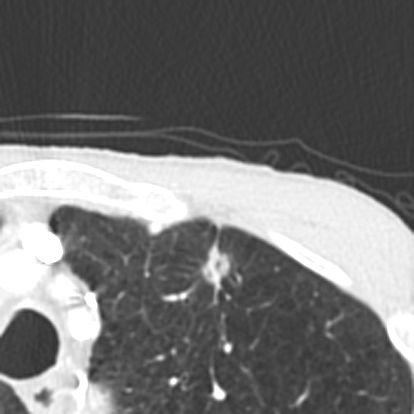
Chest CT, enlarged transverse slice, lung window.
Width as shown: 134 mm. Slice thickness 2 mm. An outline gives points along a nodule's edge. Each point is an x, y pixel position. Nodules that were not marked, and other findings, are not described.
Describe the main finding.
There is a solid nodule in the lung, measuring about 15 x 10 mm.
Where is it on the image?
Outline: 215,245 209,253 209,262 203,268 202,275 218,291 232,265 227,255.